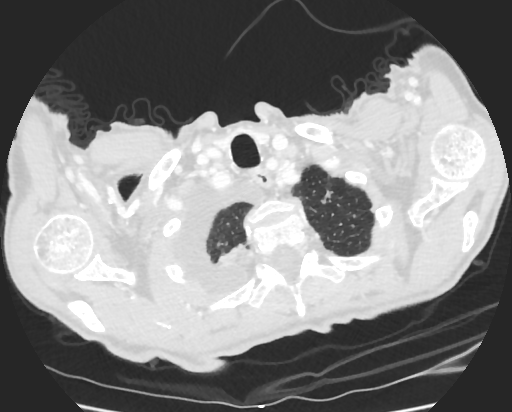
Chest CT with intravenous contrast, seven axial slices from top to bottom, lung window (level -500, width 1500 HU).
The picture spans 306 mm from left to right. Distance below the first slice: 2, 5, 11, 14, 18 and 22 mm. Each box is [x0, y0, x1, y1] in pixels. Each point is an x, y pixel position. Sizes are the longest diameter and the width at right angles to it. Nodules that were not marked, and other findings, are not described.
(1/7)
At least four nodules are seen on this slice. (1) 10 x 5 mm cluster of touching nodules or irregular nodule in the left upper lobe, peripheral, within [321, 190, 333, 204]. (2) Pulmonary nodule, 3 mm, in the left upper lobe, at (352, 225). (3) Pulmonary nodule, 3 mm, in the left upper lobe, at (354, 215). (4) 4 x 2 mm pulmonary nodule in the left upper lung, at (372, 210).
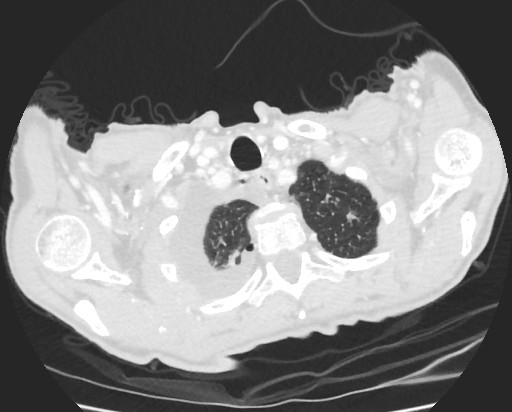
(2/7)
At least two nodules are seen on this slice. (1) 8 x 5 mm cluster of touching nodules or irregular nodule in the left upper lobe, within [321, 193, 331, 203]. (2) Irregular nodule or cluster of touching nodules, 9 x 7 mm, in the left upper lobe, within [348, 212, 359, 226].
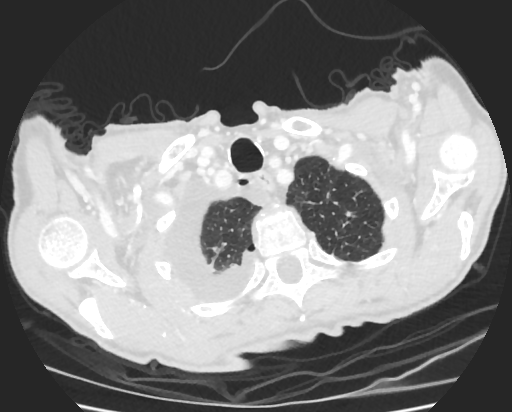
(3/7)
Two nodules are seen on this slice. (1) 3 mm subsolid pulmonary nodule in the left upper lobe, at (328, 195). (2) 4 mm pulmonary nodule in the left upper lobe, within [346, 211, 352, 217].
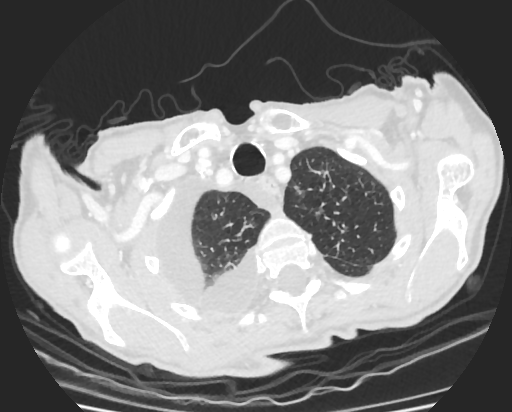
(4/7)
A pulmonary nodule is seen; it measures about 6 x 4 mm on this slice. It lies within [294, 186, 303, 194].
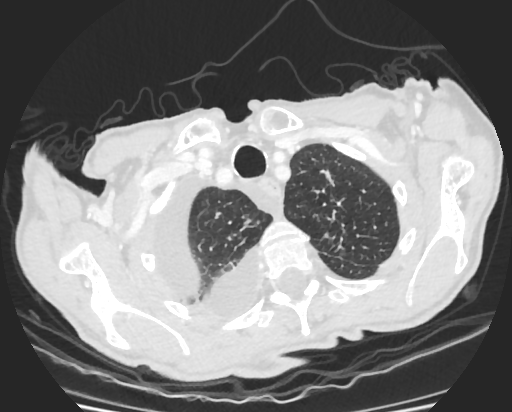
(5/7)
This slice shows a pulmonary nodule of about 4 mm in the left upper lobe. Location on the image: (327, 235).
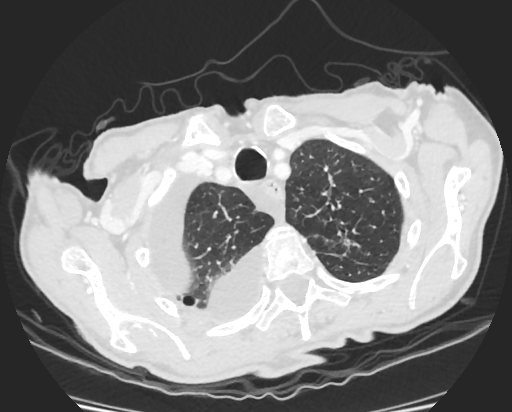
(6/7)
A solid pulmonary nodule is seen in the left upper lobe, posteriorly; it measures about 5 mm on this slice. It is larger on the slices below. It lies within [344, 240, 352, 248].
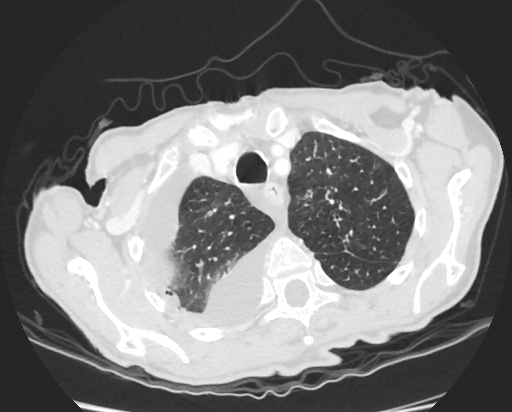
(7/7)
A solid pulmonary nodule is seen in the left upper lobe, posterior; it measures about 3 mm on this slice. It is larger on the slices above. It lies at (347, 240).
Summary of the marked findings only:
Multiple pulmonary nodules.